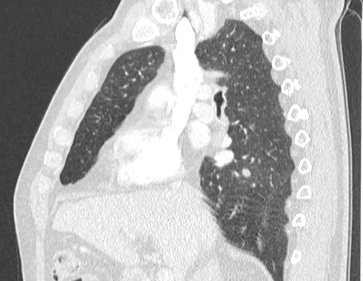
Thoracic CT, contrast-enhanced, sagittal reformat, lung window.
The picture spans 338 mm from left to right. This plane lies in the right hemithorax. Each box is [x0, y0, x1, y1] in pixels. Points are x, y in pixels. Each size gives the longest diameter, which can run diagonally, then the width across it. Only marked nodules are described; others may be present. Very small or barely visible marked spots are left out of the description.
At least two nodules are seen on this plane. (1) Solid lung nodule, 10 x 8 mm, in the right lower lobe, posterior, within [242, 168, 250, 176]. (2) Solid lung nodule, 7 x 3 mm, in the right mid lung, posterior, at (284, 114).